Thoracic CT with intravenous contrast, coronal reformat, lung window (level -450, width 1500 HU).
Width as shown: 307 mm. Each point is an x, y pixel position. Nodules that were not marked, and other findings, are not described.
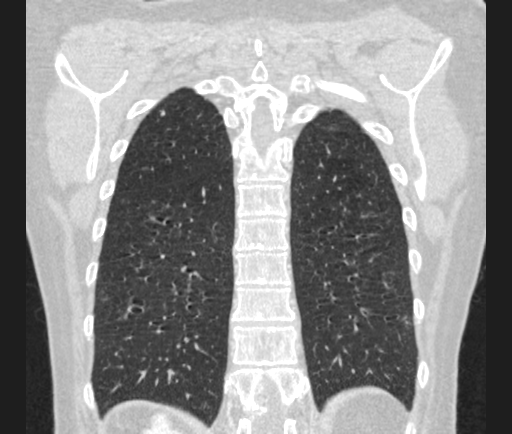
- Findings: This plane shows a nodule of about 3 mm in the right upper lung.
- Position: (163, 111).
- Impression: Nodule in the upper zone of the right lung, 3 mm.